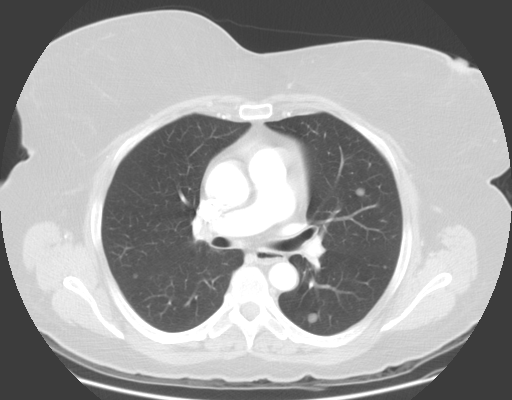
CT of the lungs, contrast-enhanced, transverse slice, lung window settings.
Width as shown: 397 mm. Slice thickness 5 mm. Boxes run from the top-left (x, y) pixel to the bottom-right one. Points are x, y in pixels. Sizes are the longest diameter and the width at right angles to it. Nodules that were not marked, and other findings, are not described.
FINDINGS: There are four pulmonary nodules on this slice. (1) 0.4 x 0.3 cm nodule in the mid zone of the right lung, posteriorly, at (135, 275). (2) 1.0 x 0.9 cm nodule in the left mid lung, posterior, close to the pleura, within (306, 313) to (318, 323). (3) 0.8 x 0.7 cm nodule in the left mid zone, surrounded by aerated lung, within (356, 187) to (364, 197). (4) Nodule, 0.4 x 0.3 cm, in the left mid zone, close to the pleura, at (384, 266).
Summary: Multiple pulmonary nodules in both lungs, up to 1.0 cm here.